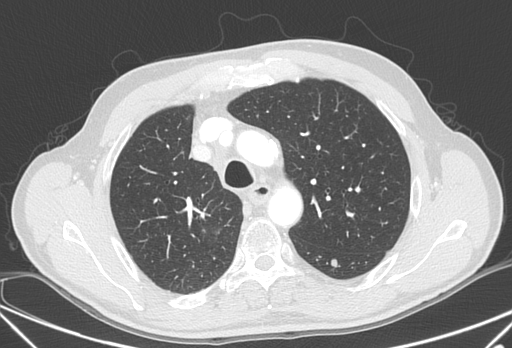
Chest CT, contrast-enhanced, whole-chest slice followed by magnified views.
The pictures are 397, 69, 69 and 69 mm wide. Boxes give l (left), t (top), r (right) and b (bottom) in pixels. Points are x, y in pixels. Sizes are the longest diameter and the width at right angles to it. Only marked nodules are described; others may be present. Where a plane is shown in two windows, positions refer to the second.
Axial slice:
Solid nodule in the left upper zone, posteriorly, peripheral, about 6 by 4 mm. It lies at (334, 263).
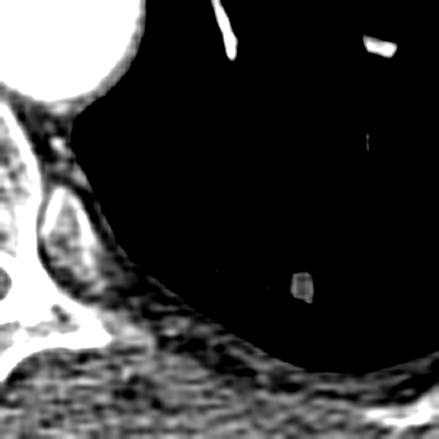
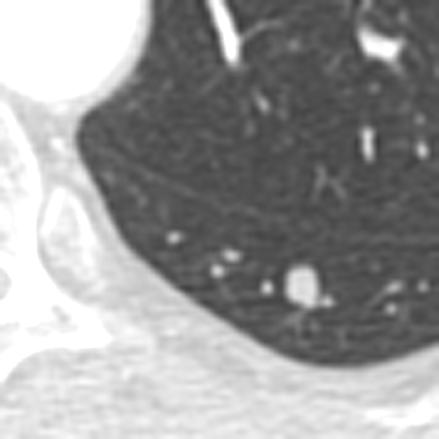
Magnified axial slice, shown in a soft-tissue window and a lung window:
It measures about 6 by 4 mm on this slice. It lies within l=291, t=272, r=315, b=309.
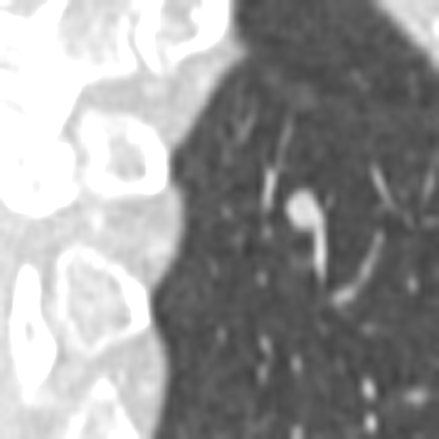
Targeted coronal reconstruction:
The nodule measures about 6 by 4 mm here. It lies within l=293, t=191, r=317, b=228.
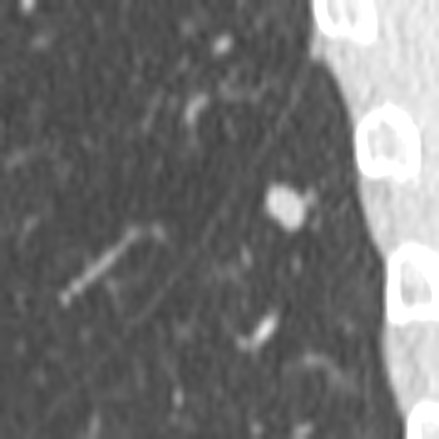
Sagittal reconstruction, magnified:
The nodule measures about 6 by 4 mm here. It lies within l=273, t=191, r=302, b=227.
IMPRESSION: Solid nodule in the left upper zone. It has a volume of about 64 mm³ and a craniocaudal extent of 6 mm.